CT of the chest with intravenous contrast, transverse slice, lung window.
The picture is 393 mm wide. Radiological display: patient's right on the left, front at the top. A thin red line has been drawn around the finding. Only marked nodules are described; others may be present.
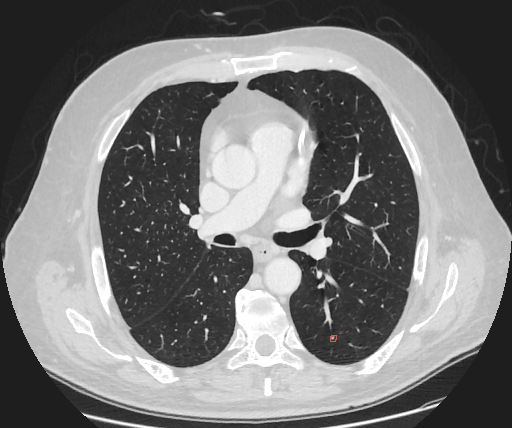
On this image: Nodule in the left mid zone, posterior, away from the chest wall, about 0.5 x 0.4 cm.
Impression: 0.5 cm nodule in the left mid zone.